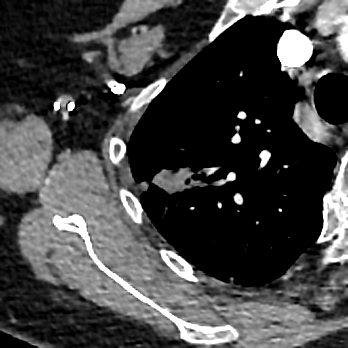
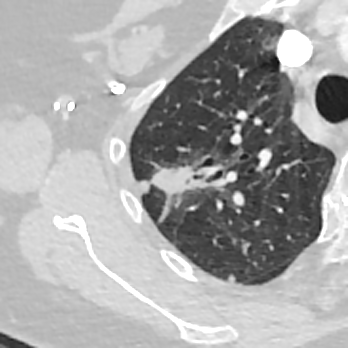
CT of the lungs, axial image, magnified, shown in a soft-tissue window and a lung window.
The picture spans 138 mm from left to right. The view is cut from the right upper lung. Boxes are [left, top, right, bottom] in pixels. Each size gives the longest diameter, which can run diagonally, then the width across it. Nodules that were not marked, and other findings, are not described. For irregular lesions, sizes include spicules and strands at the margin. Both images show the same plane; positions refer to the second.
- Findings: An irregular mass or group of merging nodules is seen in the right upper zone; it measures about 36 x 22 mm on this slice.
- Position: Its bounding box is [137, 167, 227, 223].